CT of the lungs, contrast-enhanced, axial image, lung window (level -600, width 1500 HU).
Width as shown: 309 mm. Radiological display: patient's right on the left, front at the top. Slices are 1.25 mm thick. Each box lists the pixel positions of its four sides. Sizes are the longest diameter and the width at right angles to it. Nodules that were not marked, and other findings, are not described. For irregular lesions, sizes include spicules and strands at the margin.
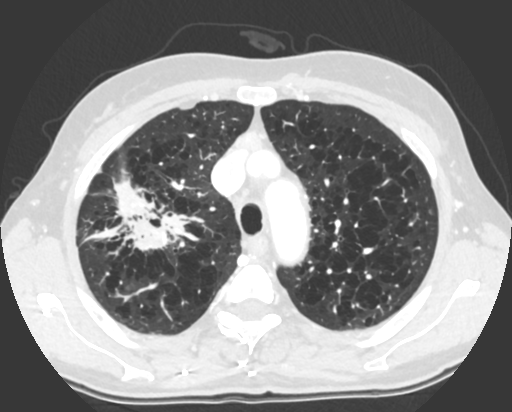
Irregular solid lung mass in the upper zone of the right lung, about 60 x 32 mm. Location on the image: left=115, top=181, right=197, bottom=249.